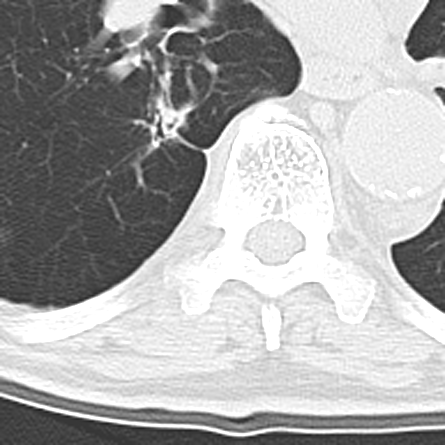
CT of the chest, axial slice, magnified, lung window settings.
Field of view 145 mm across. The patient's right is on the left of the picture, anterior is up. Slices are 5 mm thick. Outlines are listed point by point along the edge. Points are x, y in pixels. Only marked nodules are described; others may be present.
On this image: There is a nodule in the lung, measuring about 20 by 13 mm. Its outline runs through 194,104 187,101 176,106 164,95 159,98 150,125 150,139 154,148 162,149 186,127 188,114.